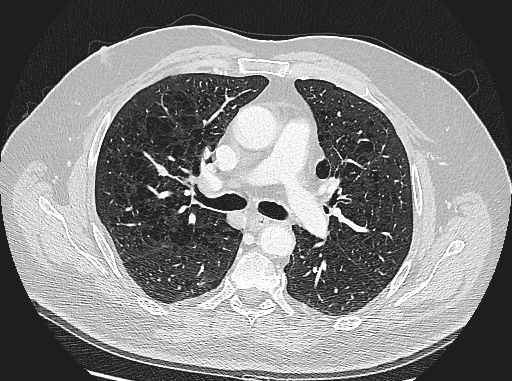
Chest CT, seven axial slices from top to bottom, lung window (level -450, width 1500 HU).
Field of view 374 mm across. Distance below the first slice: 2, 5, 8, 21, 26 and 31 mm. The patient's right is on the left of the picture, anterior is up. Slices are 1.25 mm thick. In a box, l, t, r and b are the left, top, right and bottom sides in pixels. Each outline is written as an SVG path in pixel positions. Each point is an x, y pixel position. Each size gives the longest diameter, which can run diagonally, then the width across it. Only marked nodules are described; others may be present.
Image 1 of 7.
There is a solid nodule in the right mid zone, measuring about 13 x 7 mm. Its bounding box is l=156, t=164, r=168, b=176.
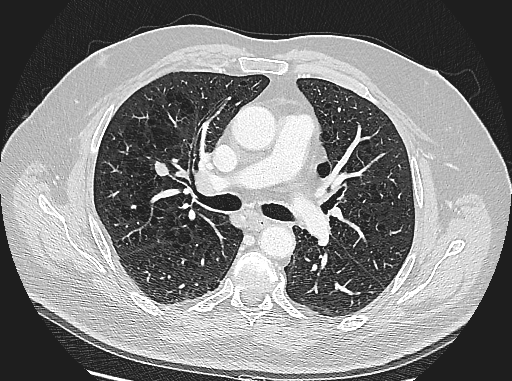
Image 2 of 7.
There is a solid nodule in the mid zone of the right lung, surrounded by aerated lung, measuring about 13 x 9 mm. It is of uniform soft-tissue density and hides the vessels within it. Its edge follows M156 162L155 164L156 172L159 175L162 176L169 174L168 169L164 163Z.
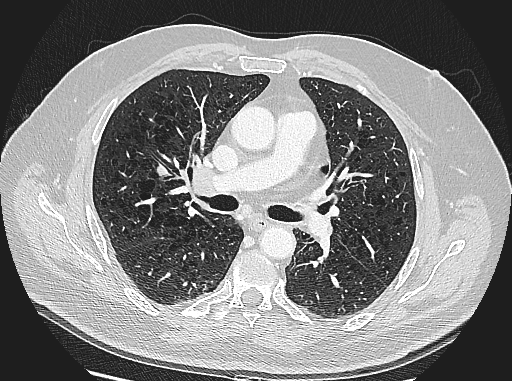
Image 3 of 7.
Solid nodule in the right mid lung, about 9 mm. Location on the image: l=157, t=165, r=168, b=175.
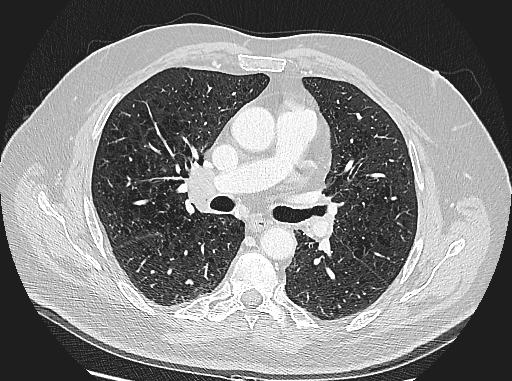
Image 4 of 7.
There is a solid nodule in the right mid zone, measuring about 5 x 3 mm. It is larger on the slices above. Location on the image: (163, 169).
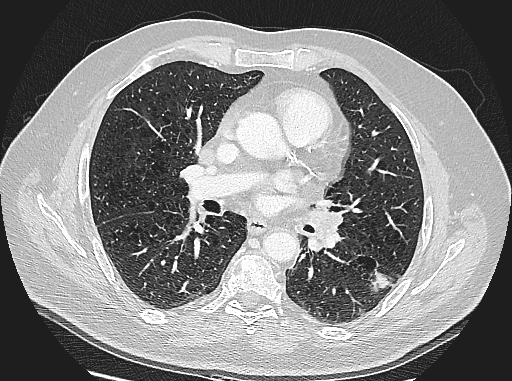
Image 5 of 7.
There is a solid nodule in the mid zone of the left lung, posteriorly, measuring about 16 x 14 mm. This slice passes near its upper edge. Outline: M376 271L375 272L376 282L372 283V287L375 292H378L386 288L390 284V281L385 275Z.
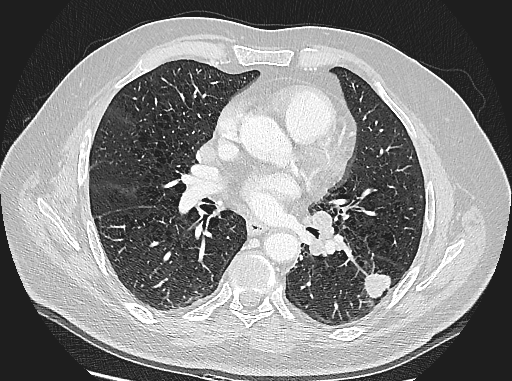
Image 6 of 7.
Solid nodule in the left mid zone, posteriorly, abutting the pleura, about 20 x 18 mm. Its outline runs through M389 277L381 274L369 275L365 280V287L367 292L375 299L380 297L384 291L388 289L390 286Z.
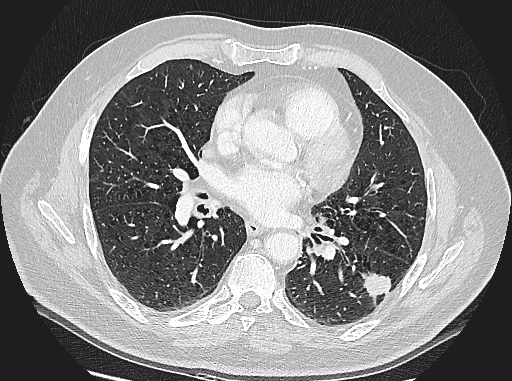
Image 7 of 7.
Solid nodule in the mid zone of the left lung, posterior, in contact with the chest wall pleura, about 25 x 20 mm. Its outline runs through M361 273L364 280L363 287L367 291L375 304L377 296L381 294H386L389 290L390 280L386 275Z.
Summary: These slices show two nodules, one in each lung.